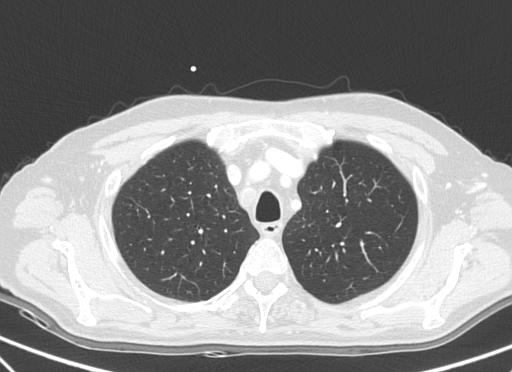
Chest CT with intravenous contrast, series of six axial images, cranial to caudal, lung window.
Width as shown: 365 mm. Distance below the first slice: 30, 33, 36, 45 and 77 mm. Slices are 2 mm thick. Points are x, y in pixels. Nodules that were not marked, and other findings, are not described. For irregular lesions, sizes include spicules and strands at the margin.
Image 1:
No nodule is marked on this slice.
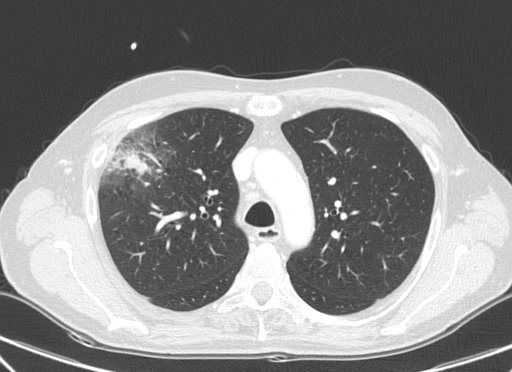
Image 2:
There is a solid mass in the upper zone of the right lung, anterior, measuring about 1.7 x 1.2 cm. It lies at (133, 161).
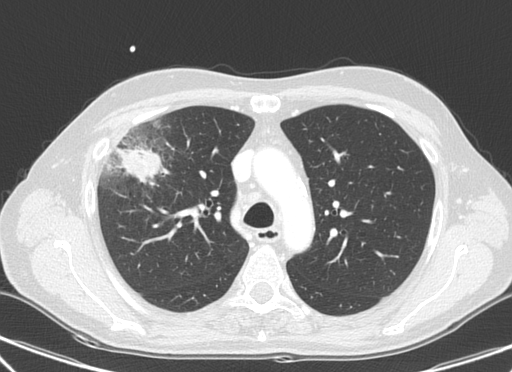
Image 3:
About 3.5 x 2.3 cm here. Location on the image: (140, 163).
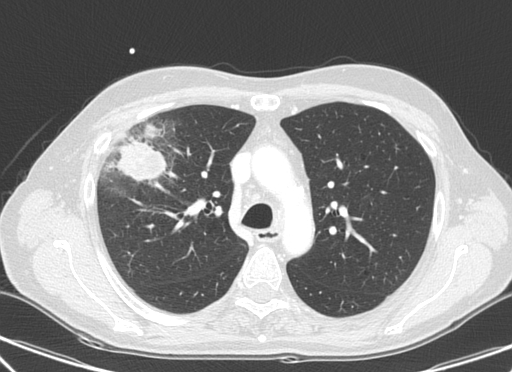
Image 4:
The mass measures about 3.6 x 2.6 cm here. It lies at (138, 160).
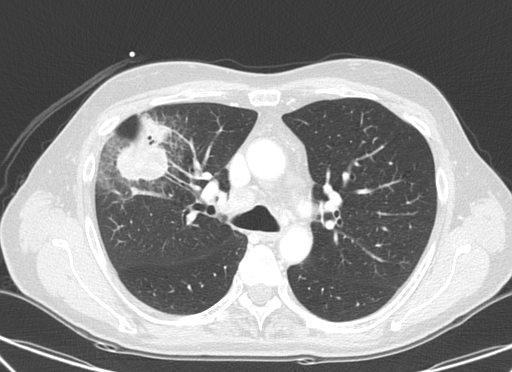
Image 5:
The mass measures about 4.8 x 3.9 cm here. Position: (147, 161).
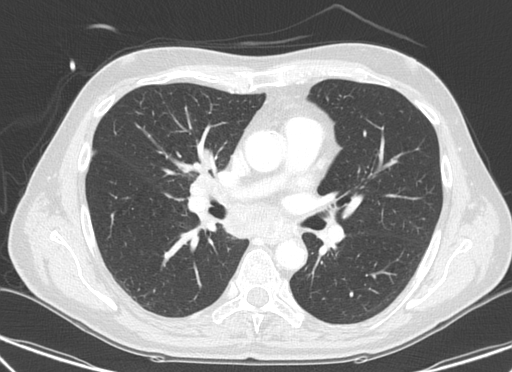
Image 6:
No nodule is recorded at this level.
Conclusion: Solid mass in the right upper lung, up to 4.8 cm on these images.